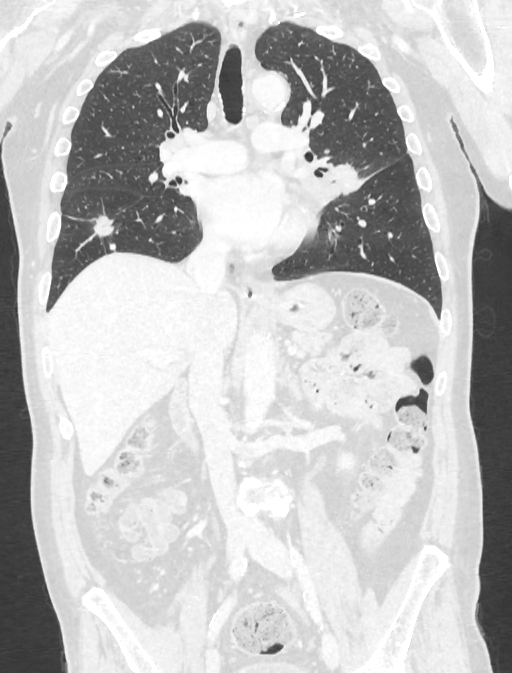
CT of the lungs, coronal reconstruction, lung window settings.
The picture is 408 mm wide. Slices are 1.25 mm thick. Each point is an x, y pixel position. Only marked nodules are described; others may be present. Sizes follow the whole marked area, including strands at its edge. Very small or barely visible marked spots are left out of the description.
- Findings: This plane shows at least two lesions. (1) Solid nodule, 0.7 x 0.6 cm, in the right lung, at (113, 246). (2) Irregular mass or group of merging nodules, 5.4 x 2.6 cm, in the left lung, at (338, 181).
- Impression: Multiple pulmonary lesions in both lungs, up to 5.4 cm here.